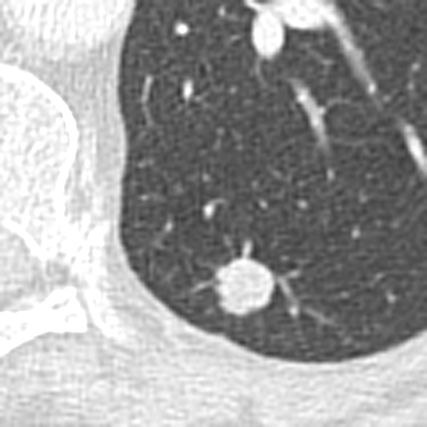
Chest CT, magnified transverse slice, lung window.
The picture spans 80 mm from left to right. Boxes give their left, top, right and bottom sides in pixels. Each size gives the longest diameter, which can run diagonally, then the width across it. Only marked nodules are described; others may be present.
Solid nodule in the lung, subpleural, about 12 by 11 mm. It is of uniform soft-tissue density and hides the vessels within it. Its bounding box is left=214, top=260, right=277, bottom=316.